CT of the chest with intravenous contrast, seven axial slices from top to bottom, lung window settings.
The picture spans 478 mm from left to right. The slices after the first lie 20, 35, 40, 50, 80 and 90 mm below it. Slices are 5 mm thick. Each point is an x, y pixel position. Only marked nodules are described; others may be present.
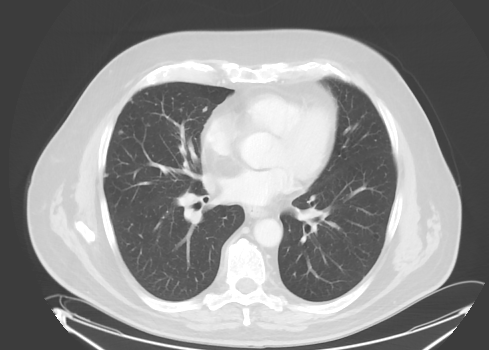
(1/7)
There are five pulmonary nodules on this slice. (1) 5 mm nodule in the right lung, in contact with the chest wall pleura, at (105, 175). (2) Nodule, 5 mm, in the right lung, anteriorly, subpleural, at (120, 132). (3) 6 by 4 mm nodule in the right lung, anterior, abutting the pleura, at (131, 99). (4) Nodule, 4 mm, in the right lung, anteriorly, close to the pleura, at (146, 93). (5) Nodule, 7 mm, in the right lung, anteriorly, at (205, 109).
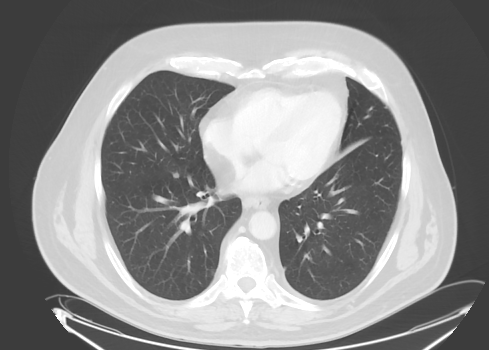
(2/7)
Nodule in the right lower zone, about 7 mm. It lies at (176, 175).
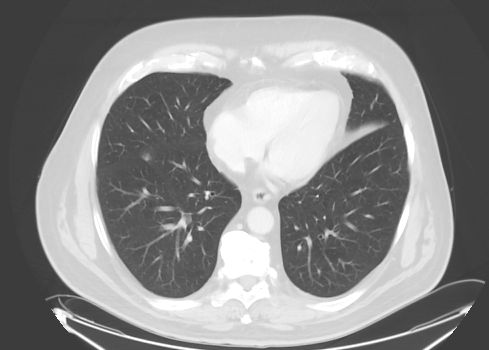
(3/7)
A nodule is seen in the lower zone of the right lung, away from the chest wall; it measures about 9 mm on this slice. It lies at (146, 156).
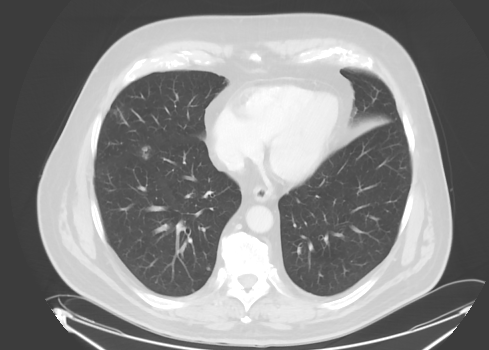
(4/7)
At least two nodules are seen on this slice. (1) Irregular nodule or cluster of touching nodules, 14 by 9 mm, in the right lower lung, away from the chest wall, at (144, 149). (2) 5 mm nodule in the lower zone of the right lung, posteriorly, at (209, 269).
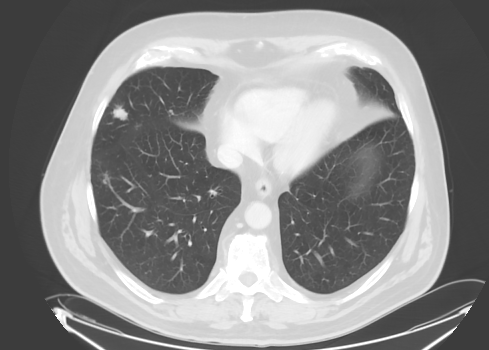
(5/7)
Nodule in the right lower zone, anteriorly, close to the pleura, about 18 by 16 mm. It lies at (120, 113).
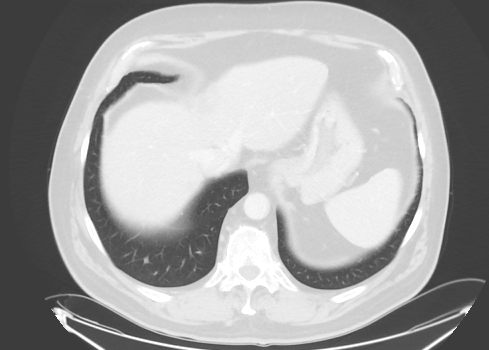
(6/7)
This slice shows a nodule of about 9 by 6 mm in the right basal zone, posteriorly, away from the chest wall. Position: (146, 260).
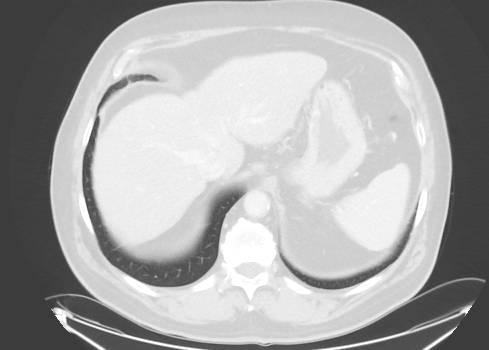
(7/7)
A nodule is seen in the basal zone of the right lung, posteriorly, peripheral; it measures about 3 mm on this slice. Distance to the pleura is about 8 mm. Position: (155, 276).
IMPRESSION: Multiple pulmonary nodules in the right lung.